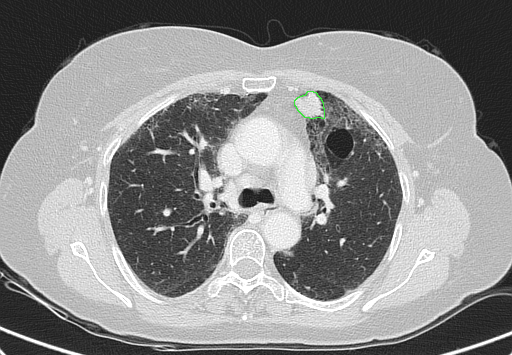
Thoracic CT, transverse slice, lung window (level -450, width 1500 HU).
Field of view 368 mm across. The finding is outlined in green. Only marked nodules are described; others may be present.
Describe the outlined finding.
There is a solid nodule in the left lung, anteriorly, measuring about 24 x 18 mm.